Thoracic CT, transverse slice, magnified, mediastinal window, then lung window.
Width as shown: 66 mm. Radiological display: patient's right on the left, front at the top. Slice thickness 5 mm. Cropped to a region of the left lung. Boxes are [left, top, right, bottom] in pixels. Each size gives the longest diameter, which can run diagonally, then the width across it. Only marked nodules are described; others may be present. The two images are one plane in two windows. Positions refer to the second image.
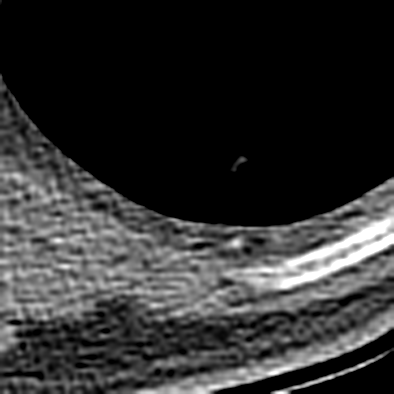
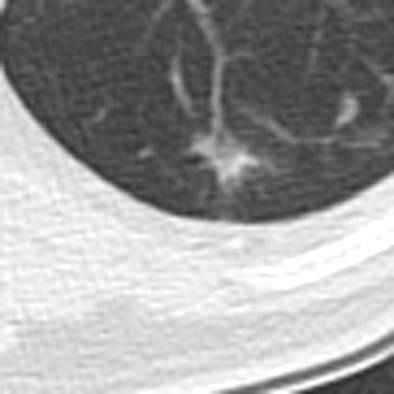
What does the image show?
Nodule in the left lung, peripheral, about 1.0 x 0.9 cm.
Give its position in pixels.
Position: [199, 134, 254, 185].